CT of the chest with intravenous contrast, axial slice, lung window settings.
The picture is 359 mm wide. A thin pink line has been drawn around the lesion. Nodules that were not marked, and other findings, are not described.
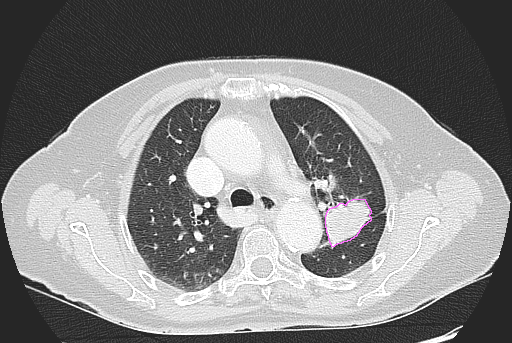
Solid lung mass in the left upper zone, against the mediastinum or hilum, about 39 by 28 mm. It is dense throughout, with no ground-glass part.